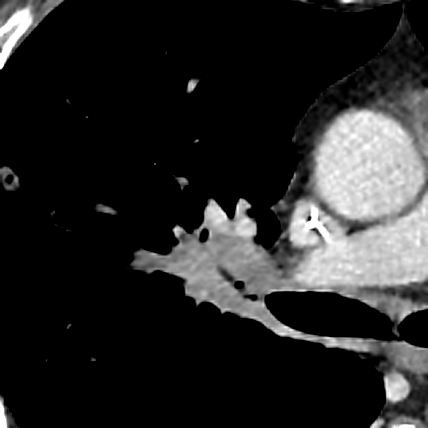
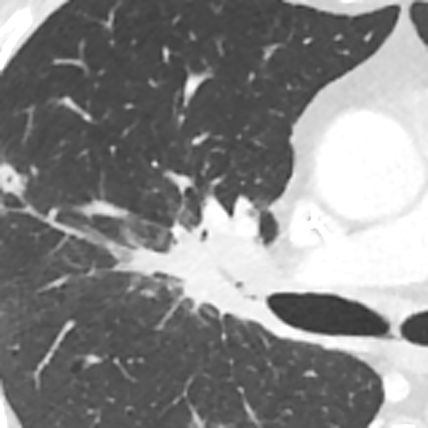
Thoracic CT, transverse slice, magnified, mediastinal window, then lung window.
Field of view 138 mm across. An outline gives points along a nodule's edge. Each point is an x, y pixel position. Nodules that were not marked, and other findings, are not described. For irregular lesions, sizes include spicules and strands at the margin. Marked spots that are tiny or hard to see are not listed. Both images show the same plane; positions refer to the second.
Lobulated or irregular solid mass in the lung, about 6.2 x 3.0 cm. It is dense throughout, with no ground-glass part. On the soft-tissue window it remains visible, about 60 HU. Its edge follows (133, 253) (131, 270) (169, 273) (191, 297) (288, 340) (305, 339) (267, 312) (265, 296) (272, 289) (290, 288) (265, 261) (250, 225) (202, 222) (165, 255) (146, 249).